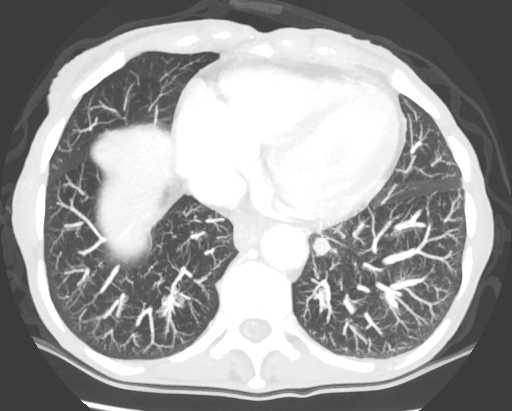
Chest CT with intravenous contrast, axial MIP over 10 mm, lung window (level -600, width 1600 HU).
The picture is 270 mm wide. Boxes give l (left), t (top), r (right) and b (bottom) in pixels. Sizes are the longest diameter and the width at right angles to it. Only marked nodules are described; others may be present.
A solid lung nodule is seen in the left basal zone; it measures about 1.1 x 1.0 cm on this projection. It lies within l=313, t=238, r=332, b=256.